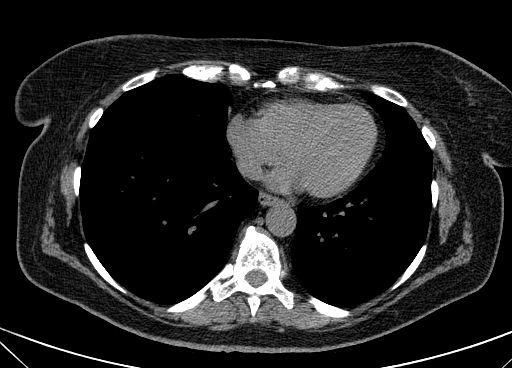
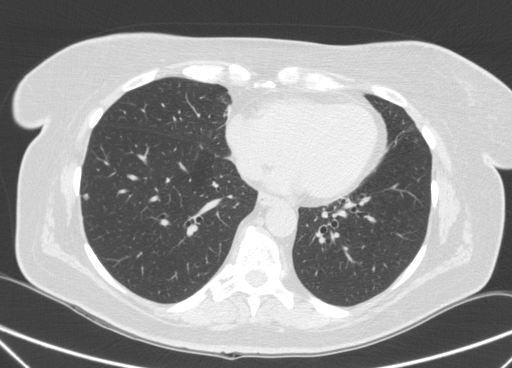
CT of the lungs, axial slice, shown in a soft-tissue window and a lung window.
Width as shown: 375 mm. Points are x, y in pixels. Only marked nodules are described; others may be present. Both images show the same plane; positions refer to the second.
On this image: Lung nodule in the right lower lung, peripheral, about 6 mm. It lies about 2 mm from the chest wall pleura. Position: (86, 196).
IMPRESSION: 6 mm lung nodule in the right lower zone.